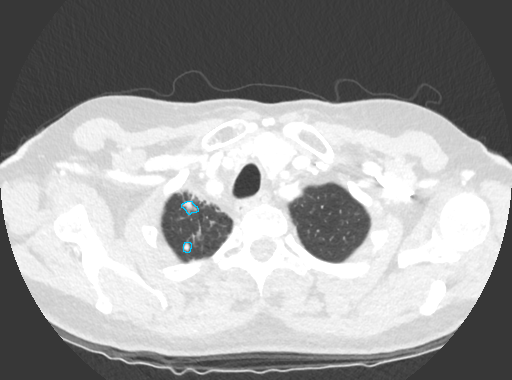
CT of the chest, contrast-enhanced, axial slice, lung window settings.
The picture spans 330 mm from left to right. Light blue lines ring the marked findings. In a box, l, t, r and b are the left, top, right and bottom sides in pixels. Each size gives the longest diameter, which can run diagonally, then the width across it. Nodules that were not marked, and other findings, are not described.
On this image: There are two pulmonary nodules on this slice. (1) Pulmonary nodule, 6 mm, in the right upper zone, posterior, peripheral, within l=184, t=243, r=190, b=251. (2) Solid pulmonary nodule, 10 x 8 mm, in the right upper lobe, within l=182, t=202, r=197, b=213.
Conclusion: Multiple pulmonary nodules in the right lung, up to 10 mm here.